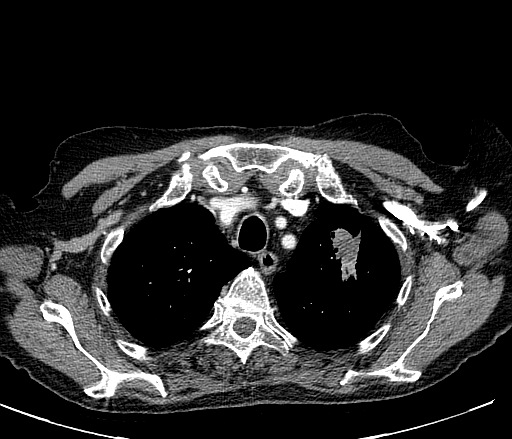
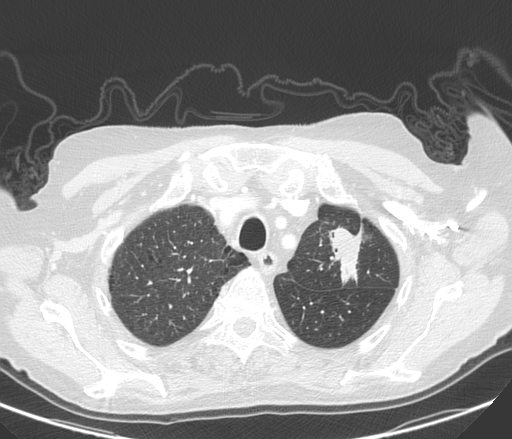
CT of the lungs with intravenous contrast, axial image through the upper lungs, mediastinal window, then lung window.
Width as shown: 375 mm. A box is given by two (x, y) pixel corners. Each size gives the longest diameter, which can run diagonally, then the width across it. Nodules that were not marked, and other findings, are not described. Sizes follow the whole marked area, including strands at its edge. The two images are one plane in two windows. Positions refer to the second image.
- Findings: There is an irregular solid mass in the left upper lung, measuring about 40 x 28 mm.
- Appearance: It is of uniform soft-tissue density and hides the vessels within it. It is of soft-tissue attenuation, about 40 HU.
- Position: It lies within (331, 228)-(360, 281).
- Impression: Upper zone of the left lung: solid mass, 40 mm.